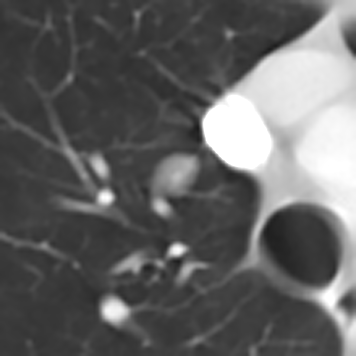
CT of the chest, magnified axial image, lung window.
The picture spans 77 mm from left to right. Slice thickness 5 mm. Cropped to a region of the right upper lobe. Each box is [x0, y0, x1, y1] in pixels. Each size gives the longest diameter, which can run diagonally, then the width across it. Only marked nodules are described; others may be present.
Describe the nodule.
There is a nodule in the right upper lobe, measuring about 12 x 9 mm.
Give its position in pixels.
It lies within [152, 155, 200, 200].